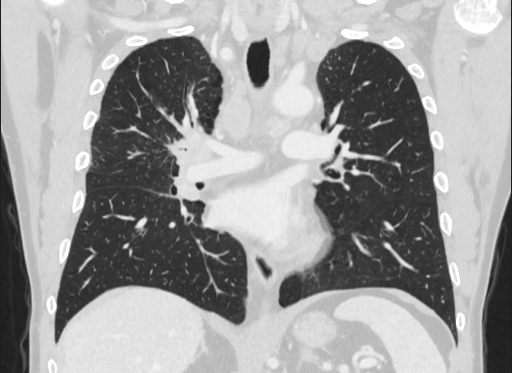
CT of the chest, contrast-enhanced, coronal reformat, lung window settings.
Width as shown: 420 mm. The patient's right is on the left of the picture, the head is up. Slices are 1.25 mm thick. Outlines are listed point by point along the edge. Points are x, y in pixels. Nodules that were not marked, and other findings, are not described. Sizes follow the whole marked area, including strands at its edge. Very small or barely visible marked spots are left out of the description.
There is a lobulated or irregular solid mass in the right lung, measuring about 39 x 38 mm. It is dense throughout, with no ground-glass part. Its outline runs through (196, 128) (181, 128) (181, 131) (186, 134) (186, 138) (169, 145) (170, 150) (178, 158) (182, 173) (185, 173) (186, 169) (194, 163) (208, 162) (212, 159) (205, 139) (195, 136).